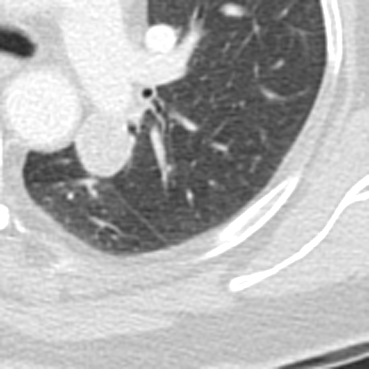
CT of the lungs, magnified axial slice, lung window (level -500, width 1500 HU).
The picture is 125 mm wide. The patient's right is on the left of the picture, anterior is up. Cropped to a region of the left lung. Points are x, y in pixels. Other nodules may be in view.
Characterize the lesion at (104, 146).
Solid nodule in the left lung, about 23 x 19 mm. It is dense throughout, with no ground-glass part.